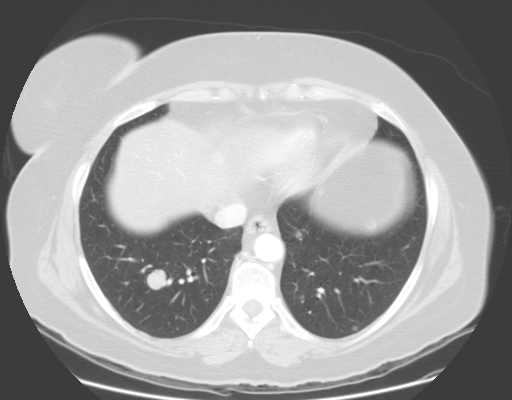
CT of the chest with intravenous contrast, axial slice, lung window settings.
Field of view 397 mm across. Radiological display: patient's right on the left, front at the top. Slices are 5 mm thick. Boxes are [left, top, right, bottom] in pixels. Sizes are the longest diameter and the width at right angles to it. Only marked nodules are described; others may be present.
{"findings": "There are three pulmonary nodules on this slice. (1) 18 x 18 mm solid lung nodule in the lower zone of the right lung, posteriorly, surrounded by aerated lung, within [147, 268, 168, 291]. (2) Lung nodule, 6 mm, in the left lower zone, surrounded by aerated lung, within [295, 232, 301, 238]. (3) 6 x 4 mm lung nodule in the lower zone of the left lung, posteriorly, in contact with the chest wall pleura, within [351, 325, 358, 330].", "impression": "Multiple pulmonary nodules in both lungs, up to 18 mm here."}